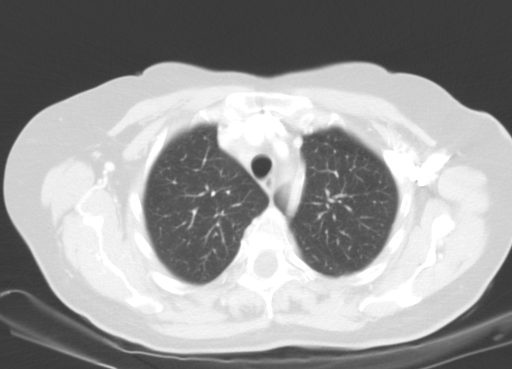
Chest CT, series of five axial images, cranial to caudal, lung window (level -600, width 1500 HU).
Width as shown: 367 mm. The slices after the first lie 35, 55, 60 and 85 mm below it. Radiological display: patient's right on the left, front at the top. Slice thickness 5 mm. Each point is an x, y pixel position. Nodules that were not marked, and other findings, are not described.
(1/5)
No nodule is marked on this slice.
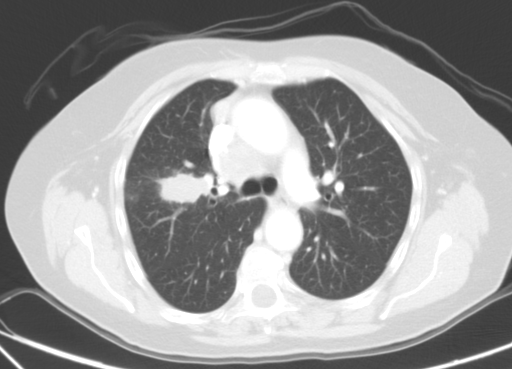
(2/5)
Solid mass in the mid zone of the right lung, abutting the pleura, about 39 by 24 mm. It is dense throughout, with no ground-glass part. Location on the image: (183, 189).
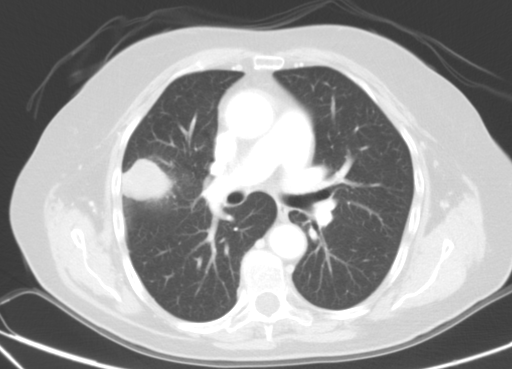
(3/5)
The mass measures about 36 by 31 mm here. Position: (145, 180).
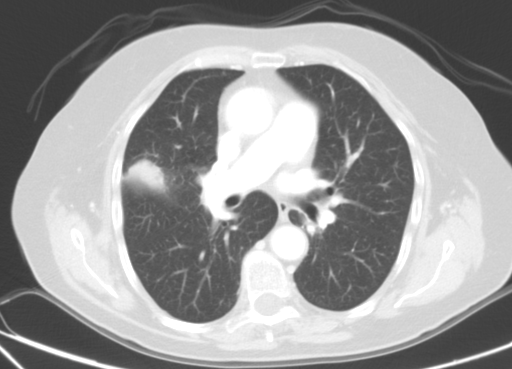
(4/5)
About 34 by 22 mm here. It lies at (146, 175).
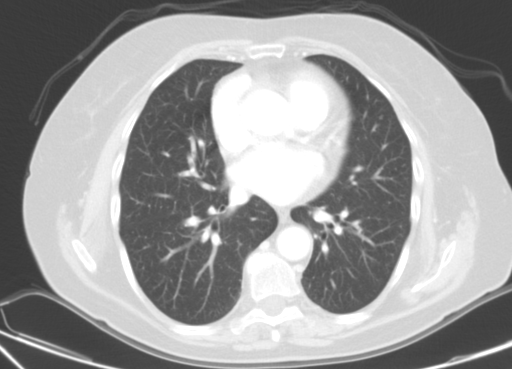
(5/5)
No nodule is recorded at this level.
Summary: Solid mass in the right mid lung, up to 39 mm on these images.